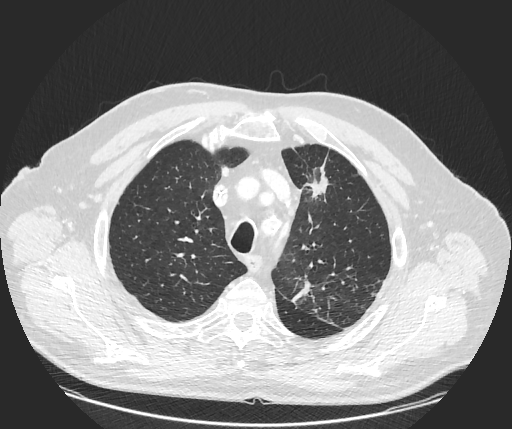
Chest CT, transverse slice at the level of the upper lung zones, lung window.
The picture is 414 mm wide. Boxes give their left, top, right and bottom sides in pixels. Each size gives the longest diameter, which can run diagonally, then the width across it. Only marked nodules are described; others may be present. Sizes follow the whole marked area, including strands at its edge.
{"findings": "There is a lobulated or irregular solid nodule in the left upper zone, anteriorly, measuring about 2.5 x 1.7 cm.", "appearance": "It is of uniform soft-tissue density and hides the vessels within it.", "position": "left=306, top=169, right=328, bottom=197."}